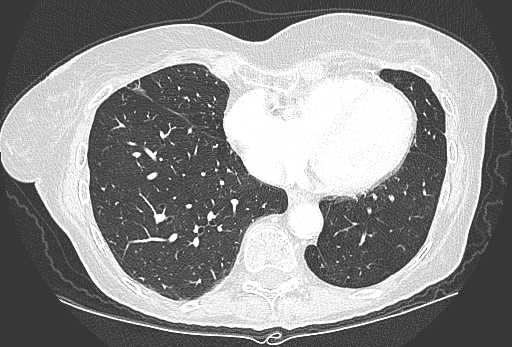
CT of the lungs with intravenous contrast, transverse slice, lung window.
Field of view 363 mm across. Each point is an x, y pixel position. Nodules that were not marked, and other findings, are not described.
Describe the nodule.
This slice shows a nodule of about 2 mm in the lower zone of the right lung, anterior. This slice passes near its lower edge.
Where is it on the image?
It lies at (190, 131).